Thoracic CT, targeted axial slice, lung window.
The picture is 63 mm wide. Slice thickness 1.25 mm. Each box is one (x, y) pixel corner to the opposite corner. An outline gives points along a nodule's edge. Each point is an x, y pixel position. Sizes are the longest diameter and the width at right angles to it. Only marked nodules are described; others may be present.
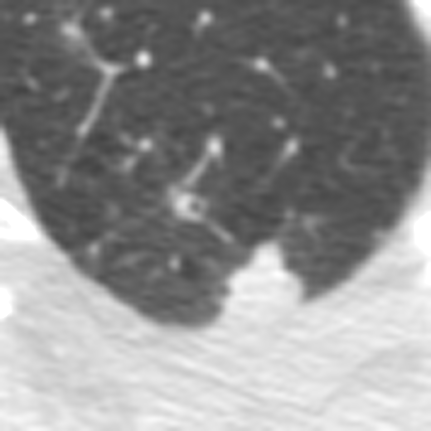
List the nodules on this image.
This slice shows three pulmonary nodules. (1) Nodule, 4 mm, within (63, 24) to (84, 42). (2) Solid nodule, 4 mm, within (174, 194) to (193, 220). (3) 16 by 11 mm solid nodule, outline 279,243 263,243 251,264 230,280 213,323 216,333 293,313 303,303 304,284 290,273.